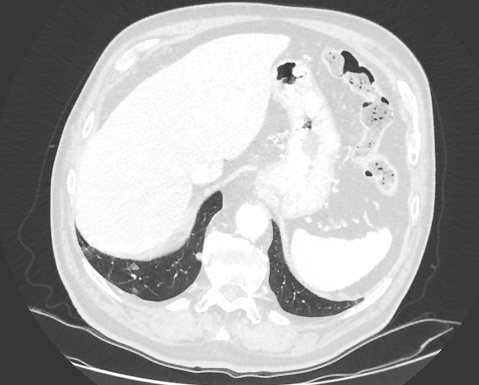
CT of the lungs, axial slice, lung window.
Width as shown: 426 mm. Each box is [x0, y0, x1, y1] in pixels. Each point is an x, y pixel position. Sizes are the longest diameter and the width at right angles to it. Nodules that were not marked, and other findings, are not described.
{"findings": "Three nodules are seen on this slice. (1) Pulmonary nodule, 0.7 x 0.6 cm, in the right lower zone, within [131, 264, 137, 269]. (2) Pulmonary nodule, 0.5 x 0.4 cm, in the right lower zone, posteriorly, in contact with the chest wall pleura, at (135, 290). (3) 0.8 x 0.6 cm pulmonary nodule in the lower zone of the right lung, at (199, 255).", "impression": "Multiple pulmonary nodules in the right lung, up to 0.8 cm here."}